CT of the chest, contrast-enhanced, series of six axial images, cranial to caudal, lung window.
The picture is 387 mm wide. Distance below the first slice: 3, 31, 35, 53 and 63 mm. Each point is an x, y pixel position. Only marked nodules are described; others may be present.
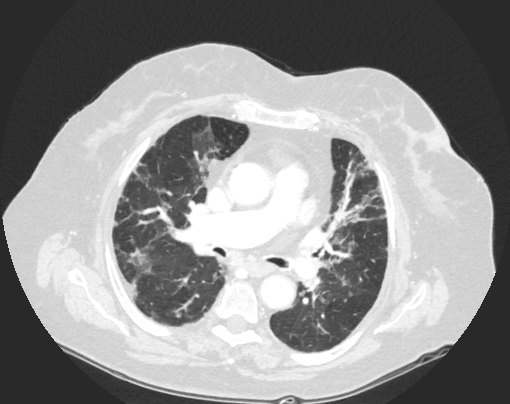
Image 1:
No nodule is recorded at this level.
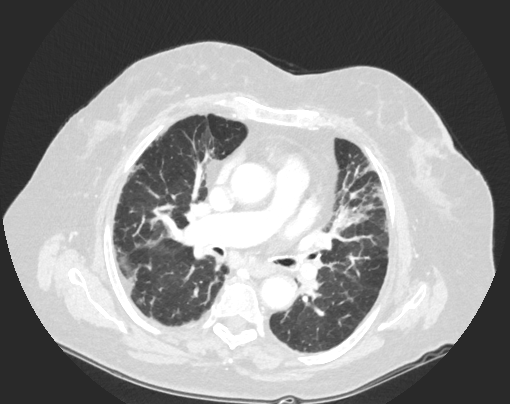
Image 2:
No nodule is recorded at this level.
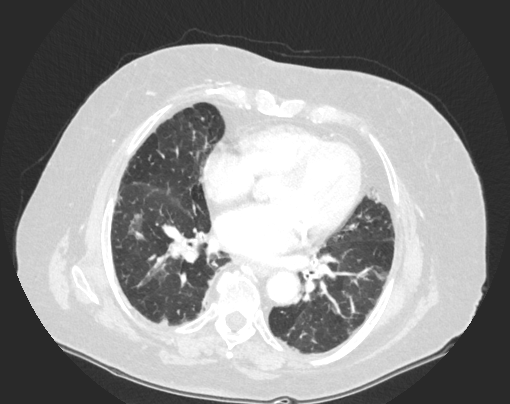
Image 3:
This slice shows a nodule of about 0.3 x 0.2 cm in the right lung, anterior. It is larger on the slices above. Position: (202, 119).
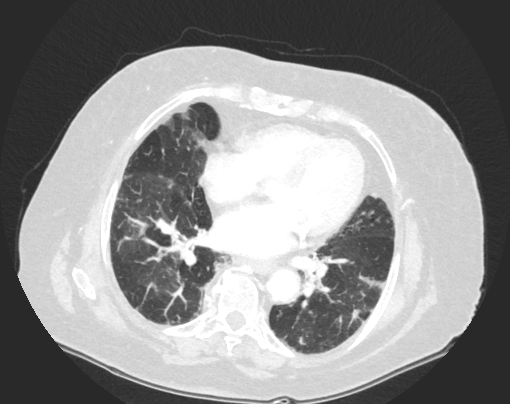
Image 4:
A nodule is seen in the right lung, anterior; it measures about 0.3 x 0.3 cm on this slice. It lies at (204, 126).
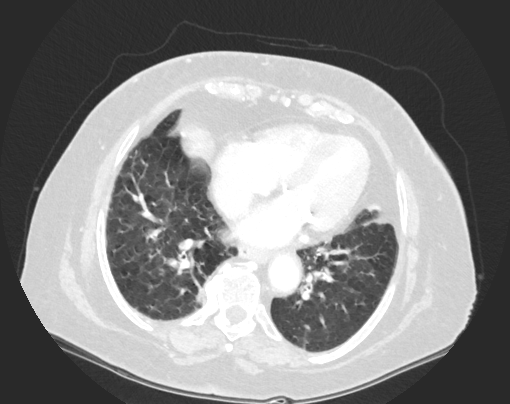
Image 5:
No nodule is recorded at this level.
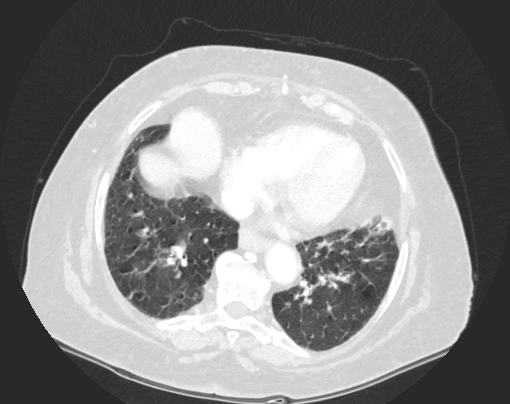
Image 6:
No nodule is marked on this slice.
IMPRESSION: Two nodules are seen on these slices in the right lung.